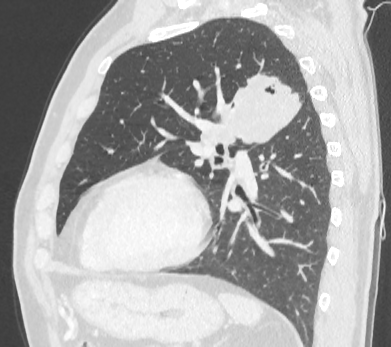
CT of the lungs, sagittal reformat, lung window (level -600, width 1600 HU).
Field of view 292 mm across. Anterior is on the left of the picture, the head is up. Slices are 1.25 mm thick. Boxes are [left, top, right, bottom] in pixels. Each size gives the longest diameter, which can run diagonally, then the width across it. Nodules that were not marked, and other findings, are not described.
Solid mass in the upper zone, posterior, about 72 x 49 mm. Location on the image: [209, 75, 299, 143].